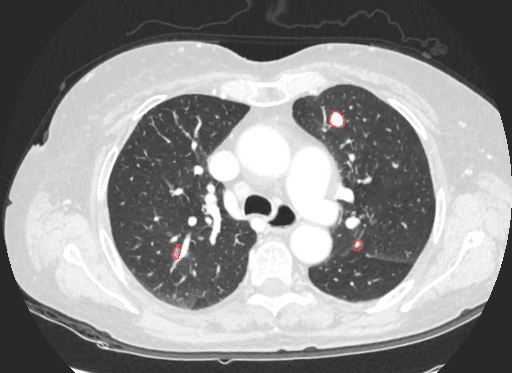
Thoracic CT, axial slice, lung window.
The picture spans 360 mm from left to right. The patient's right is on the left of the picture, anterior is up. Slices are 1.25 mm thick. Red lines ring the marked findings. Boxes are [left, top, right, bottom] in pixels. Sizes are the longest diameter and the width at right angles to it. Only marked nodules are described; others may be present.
On this image: This slice shows three pulmonary nodules. (1) 10 by 4 mm solid nodule in the right lung, posterior, within [173, 245, 180, 258]. (2) 12 by 10 mm solid nodule in the left upper lobe, anterior, surrounded by aerated lung, within [330, 112, 343, 126]. (3) Nodule, 7 by 4 mm, in the left upper zone, posteriorly, within [355, 241, 361, 249].
Conclusion: Multiple pulmonary nodules in both lungs, up to 12 mm here.